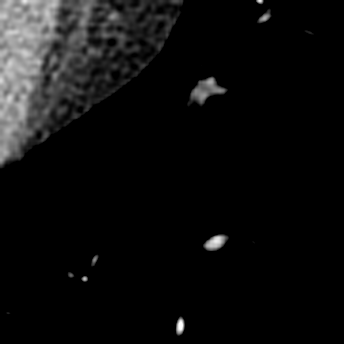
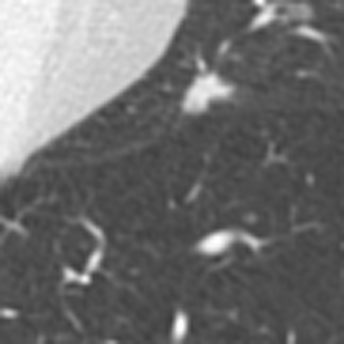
CT of the lungs, magnified axial slice, shown in a soft-tissue window and a lung window.
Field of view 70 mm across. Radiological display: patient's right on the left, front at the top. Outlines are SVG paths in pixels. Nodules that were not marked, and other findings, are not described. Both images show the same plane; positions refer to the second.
{"findings": "A solid nodule is seen in the lung, away from the chest wall; it measures about 1.0 x 0.7 cm on this slice.", "appearance": "It is dense throughout, with no ground-glass part.", "position": "Its edge follows M217 76L202 72L189 89L187 112L194 116L209 112L211 104L225 96Z.", "impression": "Solid nodule in the lung, mean diameter 0.8 cm."}